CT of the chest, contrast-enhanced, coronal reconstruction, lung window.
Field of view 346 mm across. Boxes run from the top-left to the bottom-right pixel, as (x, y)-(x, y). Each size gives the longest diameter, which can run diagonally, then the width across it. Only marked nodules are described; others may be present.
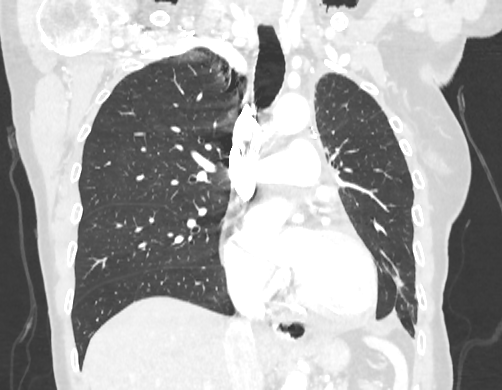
Description: Solid nodule in the left lower zone, about 9 x 6 mm. It is of uniform soft-tissue density and hides the vessels within it. It lies within (394, 278)-(403, 287).
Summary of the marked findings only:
Solid nodule in the left lower zone, 8 mm in average diameter.